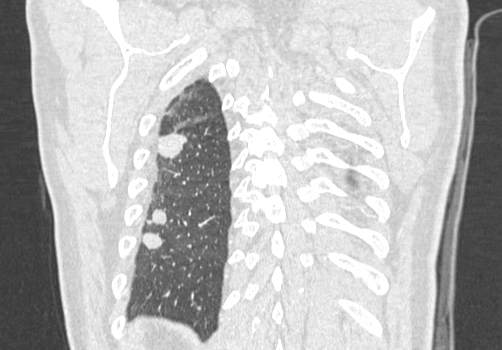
CT of the lungs with intravenous contrast, coronal reconstruction, lung window settings.
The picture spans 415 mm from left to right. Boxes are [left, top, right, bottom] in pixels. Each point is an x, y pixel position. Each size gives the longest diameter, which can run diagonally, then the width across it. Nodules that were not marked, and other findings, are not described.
There are four pulmonary nodules on this plane. (1) 18 by 14 mm solid nodule in the right lower lobe, within [143, 233, 162, 248]. (2) 18 by 13 mm solid nodule in the right lower lobe, within [147, 211, 167, 223]. (3) 26 by 21 mm solid nodule in the right mid zone, within [158, 133, 186, 158]. (4) Nodule, 4 mm, in the right lower lung, at (199, 308).